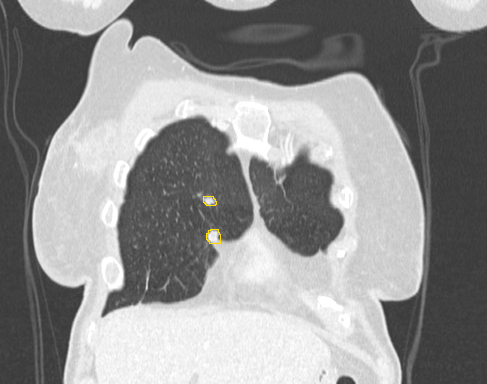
CT of the chest with intravenous contrast, coronal reformatted image, lung window (level -600, width 1600 HU).
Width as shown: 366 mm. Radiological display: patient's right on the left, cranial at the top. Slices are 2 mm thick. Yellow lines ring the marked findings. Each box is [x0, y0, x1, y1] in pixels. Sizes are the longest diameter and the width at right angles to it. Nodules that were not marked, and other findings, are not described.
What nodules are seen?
There are two pulmonary nodules on this plane. (1) 1.0 x 0.7 cm pulmonary nodule in the mid zone of the right lung, within [204, 197, 215, 204]. (2) Solid pulmonary nodule, 1.2 x 1.0 cm, in the right lung, within [207, 230, 219, 242].